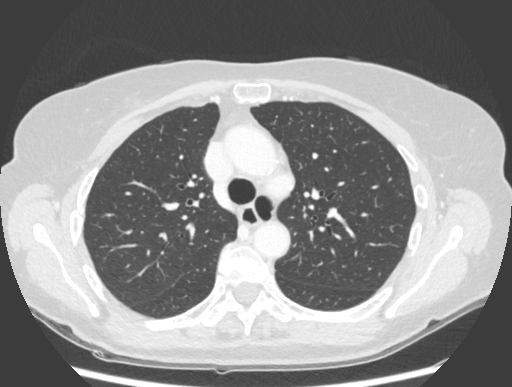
Chest CT with intravenous contrast, four axial slices from top to bottom, lung window.
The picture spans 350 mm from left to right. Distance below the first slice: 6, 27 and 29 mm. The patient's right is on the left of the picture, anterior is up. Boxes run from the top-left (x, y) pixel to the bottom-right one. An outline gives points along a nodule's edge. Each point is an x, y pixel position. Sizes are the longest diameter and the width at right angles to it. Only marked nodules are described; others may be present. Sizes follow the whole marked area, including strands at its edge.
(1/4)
No nodule is recorded at this level.
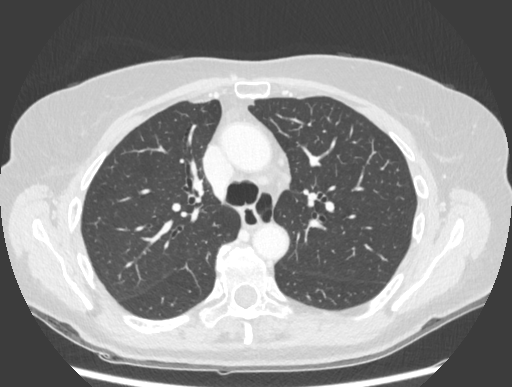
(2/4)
No marked nodule on this slice.
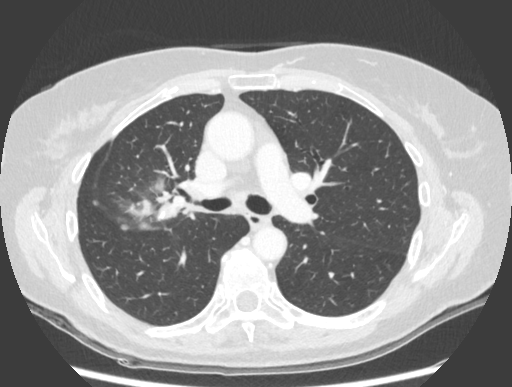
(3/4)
There are two pulmonary lesions on this slice. (1) 6 mm pulmonary nodule in the right mid lung, away from the chest wall, within (121, 223) to (129, 230). (2) 40 x 33 mm solid lung mass in the right mid zone, against the mediastinum or hilum, within (125, 177) to (179, 230).
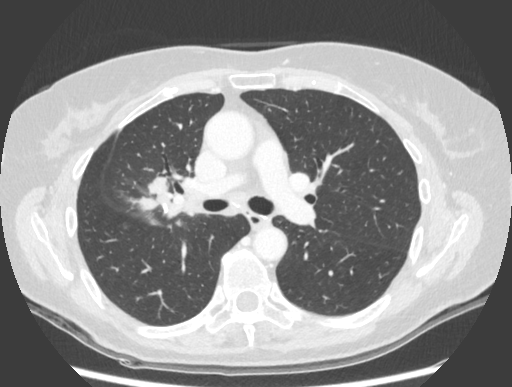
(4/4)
This slice shows a solid lung mass of about 35 x 27 mm in the right mid zone, abutting the mediastinal or hilar structures. Its outline runs through 131,199 143,211 165,202 169,217 181,208 172,204 167,195 166,177 159,177 149,184 148,193 154,194 154,199.
Summary: Multiple pulmonary lesions in the right lung.